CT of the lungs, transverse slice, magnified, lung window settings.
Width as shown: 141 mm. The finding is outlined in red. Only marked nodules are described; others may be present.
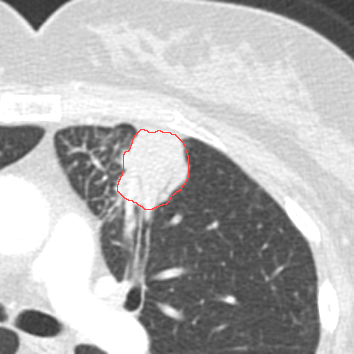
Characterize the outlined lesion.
Solid mass in the lung, about 31 by 28 mm.
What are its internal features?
It is of uniform soft-tissue density and hides the vessels within it.